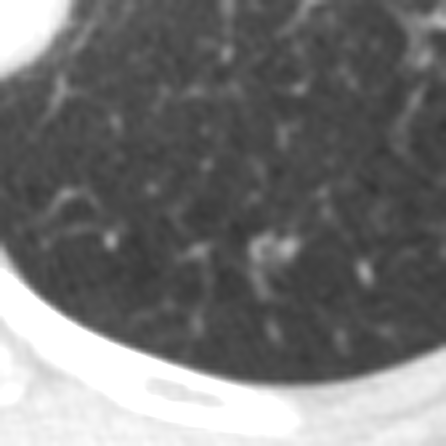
CT of the lungs, axial slice, magnified, lung window (level -550, width 1400 HU).
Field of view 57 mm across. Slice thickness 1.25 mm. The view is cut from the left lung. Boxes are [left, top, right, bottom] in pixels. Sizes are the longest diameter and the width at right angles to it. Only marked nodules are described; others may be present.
There is a nodule in the left lung, measuring about 0.6 x 0.6 cm. Location on the image: [250, 234, 296, 270].